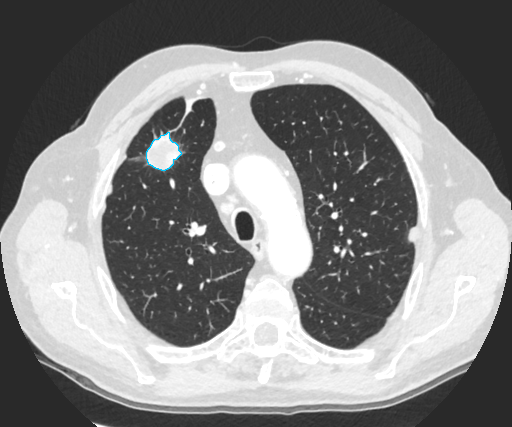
Chest CT with intravenous contrast, transverse slice through the upper lungs, lung window settings.
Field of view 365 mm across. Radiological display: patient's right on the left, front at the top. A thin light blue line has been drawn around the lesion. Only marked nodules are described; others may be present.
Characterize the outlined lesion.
This slice shows a solid mass of about 2.6 x 2.4 cm in the right upper zone, anteriorly.